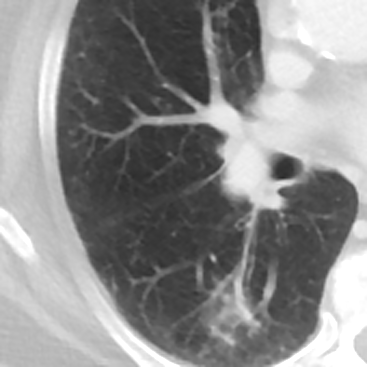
CT of the lungs, five magnified axial slices from top to bottom, lung window.
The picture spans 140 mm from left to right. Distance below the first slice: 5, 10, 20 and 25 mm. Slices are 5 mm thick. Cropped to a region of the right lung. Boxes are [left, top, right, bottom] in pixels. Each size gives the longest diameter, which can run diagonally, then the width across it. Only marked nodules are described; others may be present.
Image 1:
Two nodules are seen on this slice. (1) Solid mass, 2.4 x 2.1 cm, in the right lung, within [207, 283, 262, 346]. (2) 2.2 x 2.0 cm solid mass in the right lung, within [222, 145, 271, 200].
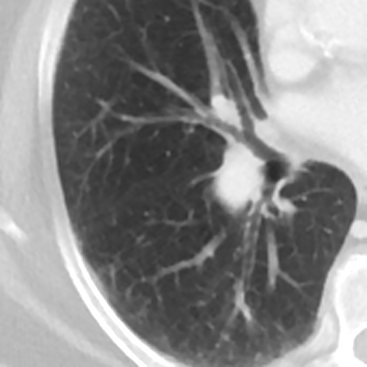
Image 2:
This slice shows a solid mass of about 2.7 x 2.2 cm in the right lung. It lies within [214, 147, 267, 215].
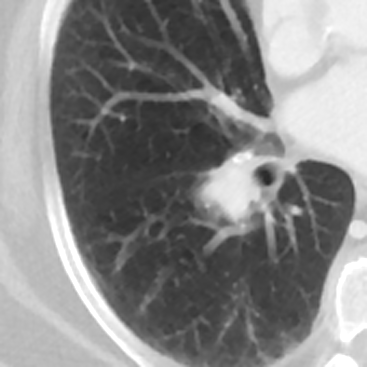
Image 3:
Solid mass in the right lung, about 3.0 x 2.2 cm. Position: [201, 153, 266, 221].
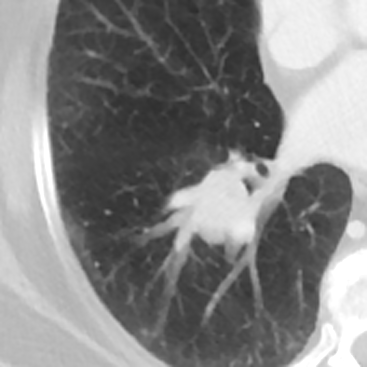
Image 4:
Solid mass in the right lung, about 3.2 x 3.0 cm. It is dense throughout, with no ground-glass part. Its bounding box is [181, 169, 260, 246].
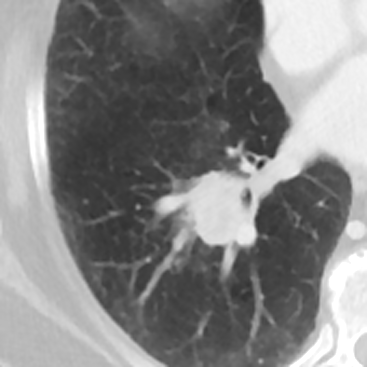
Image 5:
Solid mass in the right lung, about 3.0 x 2.8 cm. Its bounding box is [184, 171, 249, 245].
Impression: Two lesions are seen on these slices in the right lung.